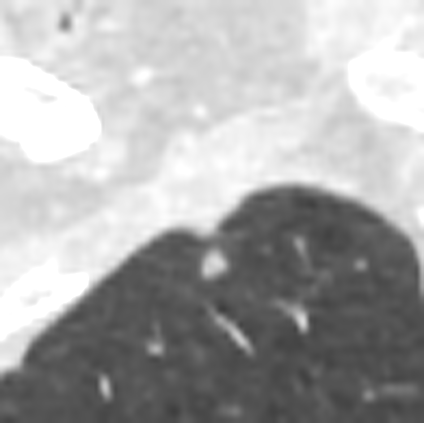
CT of the chest, coronal reformatted image, magnified, lung window settings.
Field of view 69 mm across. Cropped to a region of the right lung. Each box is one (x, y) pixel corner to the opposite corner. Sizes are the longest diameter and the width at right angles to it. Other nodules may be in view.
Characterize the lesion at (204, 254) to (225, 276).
Nodule in the right lung, about 0.4 x 0.3 cm.